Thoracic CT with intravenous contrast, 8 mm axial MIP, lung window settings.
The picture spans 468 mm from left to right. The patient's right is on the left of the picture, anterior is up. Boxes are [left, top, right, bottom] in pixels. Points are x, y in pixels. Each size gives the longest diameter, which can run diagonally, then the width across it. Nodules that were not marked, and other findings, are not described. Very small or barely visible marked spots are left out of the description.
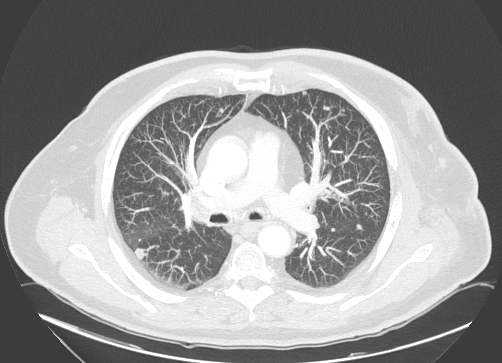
{"findings": "This projection shows at least seven nodules. (1) 12 by 11 mm solid nodule in the mid zone of the right lung, posteriorly, within [135, 248, 147, 260]. (2) 3 mm nodule in the right lung, posterior, at (158, 246). (3) Nodule, 4 mm, in the right lung, anterior, at (222, 110). (4) 5 mm nodule in the mid zone of the left lung, anteriorly, at (304, 92). (5) 6 mm nodule in the left lung, anterior, within [324, 107, 330, 110]. (6) Nodule, 5 mm, in the left mid zone, at (334, 230). (7) Nodule, 6 by 4 mm, in the left lung, at (359, 227).", "impression": "Multiple pulmonary nodules in both lungs, up to 12 mm here."}